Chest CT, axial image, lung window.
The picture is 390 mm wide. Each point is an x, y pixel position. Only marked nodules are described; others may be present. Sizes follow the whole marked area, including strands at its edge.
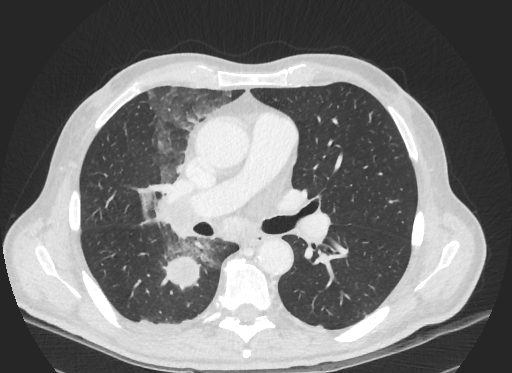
Description: A solid lung mass is seen in the right lung, posterior; it measures about 30 by 24 mm on this slice. It lies at (184, 271).